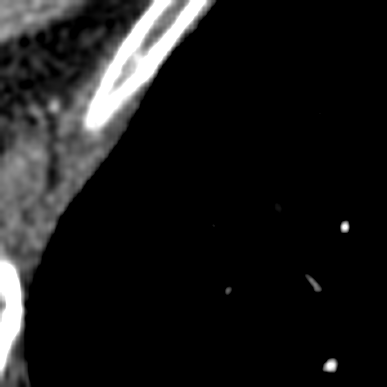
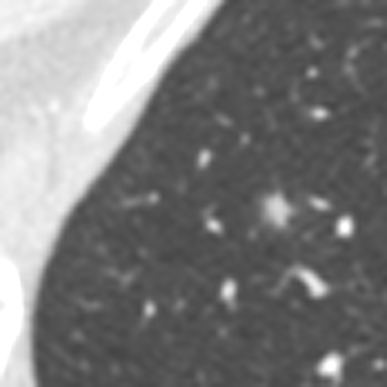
CT of the lungs, magnified transverse slice, shown in a soft-tissue window and a lung window.
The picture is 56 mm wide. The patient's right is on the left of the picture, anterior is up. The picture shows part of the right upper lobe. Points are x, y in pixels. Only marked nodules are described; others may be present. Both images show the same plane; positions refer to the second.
On this image: Nodule in the right upper lobe, away from the chest wall, about 4 mm. Location on the image: (280, 211).
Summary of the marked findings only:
Nodule in the right upper lobe, mean diameter 4 mm.